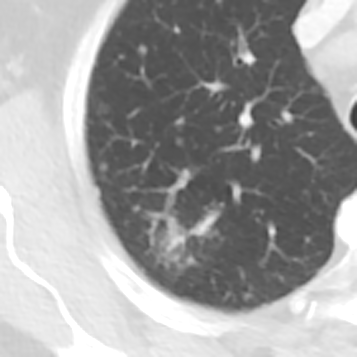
CT of the chest, targeted axial image, lung window.
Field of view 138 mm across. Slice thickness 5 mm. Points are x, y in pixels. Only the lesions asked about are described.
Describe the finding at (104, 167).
Nodule, about 3 mm.
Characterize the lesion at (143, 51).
Nodule, about 4 mm.
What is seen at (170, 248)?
Nodule, about 22 x 16 mm.